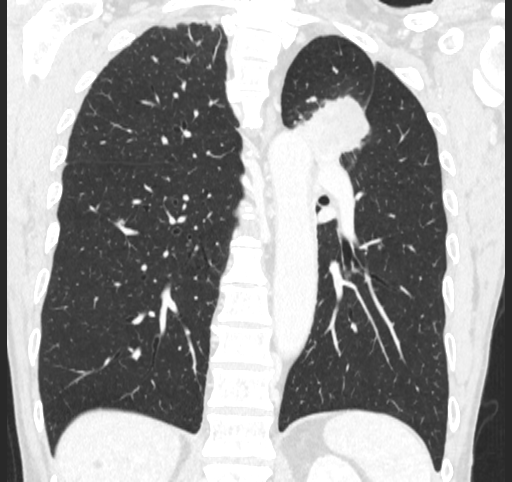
Chest CT, contrast-enhanced, coronal reformat, lung window (level -550, width 1400 HU).
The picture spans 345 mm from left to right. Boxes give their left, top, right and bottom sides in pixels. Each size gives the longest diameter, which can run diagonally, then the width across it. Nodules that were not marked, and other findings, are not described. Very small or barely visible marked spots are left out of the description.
Description: A solid lung mass is seen in the left upper lung; it measures about 51 x 45 mm on this plane. It is dense throughout, with no ground-glass part. Its bounding box is left=294, top=96, right=369, bottom=164.